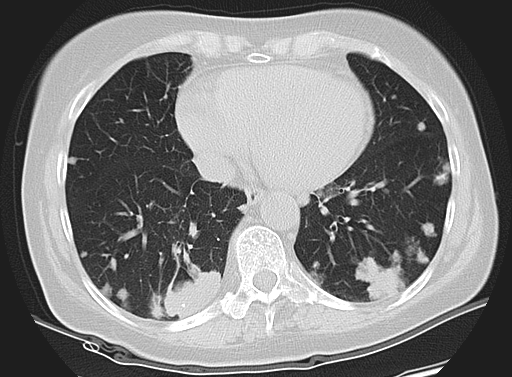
Thoracic CT, transverse slice, lung window settings.
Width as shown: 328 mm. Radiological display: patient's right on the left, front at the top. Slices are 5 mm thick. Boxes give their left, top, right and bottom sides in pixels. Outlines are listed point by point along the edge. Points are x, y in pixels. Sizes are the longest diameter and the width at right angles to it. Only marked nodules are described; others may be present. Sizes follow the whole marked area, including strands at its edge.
- Findings: This slice shows at least ten lesions. (1) Nodule, 0.6 x 0.5 cm, in the right lower lung, in contact with the chest wall pleura, within left=69, top=157, right=77, bottom=164. (2) Nodule, 0.5 x 0.4 cm, in the right lower zone, posteriorly, against the costal pleura, within left=80, top=252, right=86, bottom=258. (3) 4.9 x 2.3 cm solid mass in the right lower lobe, posteriorly, within left=153, top=273, right=219, bottom=319. (4) Nodule, 0.6 x 0.4 cm, in the lower zone of the left lung, posterior, within left=313, top=262, right=319, bottom=271. (5) Nodule, 1.2 x 0.7 cm, in the left lower lung, posterior, within left=308, top=272, right=324, bottom=285. (6) Group of merging nodules or irregular mass, 3.6 x 3.4 cm, in the left lower lobe, posterior, in contact with the chest wall pleura, within left=356, top=252, right=406, bottom=300. (7) Nodule, 0.4 x 0.3 cm, in the left lower lung, anterior, at (394, 96). (8) Cluster of touching nodules or irregular nodule, 1.6 x 1.4 cm, in the left lower lobe, posterior, abutting the pleura, outline (424, 241) (419, 248) (409, 248) (407, 251) (408, 255) (412, 256) (417, 248) (419, 250) (417, 261) (420, 264) (428, 263) (427, 257) (422, 253) (420, 249) (423, 247). (9) Solid nodule, 0.6 x 0.6 cm, in the lower zone of the left lung, within left=418, top=122, right=426, bottom=131. (10) Nodule, 1.8 x 0.9 cm, in the lower zone of the left lung, within left=435, top=161, right=451, bottom=185.